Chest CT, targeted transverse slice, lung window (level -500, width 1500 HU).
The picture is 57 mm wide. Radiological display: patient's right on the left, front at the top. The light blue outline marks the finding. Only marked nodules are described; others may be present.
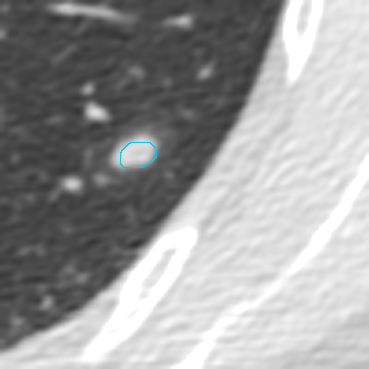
FINDINGS: Nodule in the lung, peripheral, about 0.5 x 0.4 cm.
IMPRESSION: Nodule in the lung, 0.5 cm in average diameter.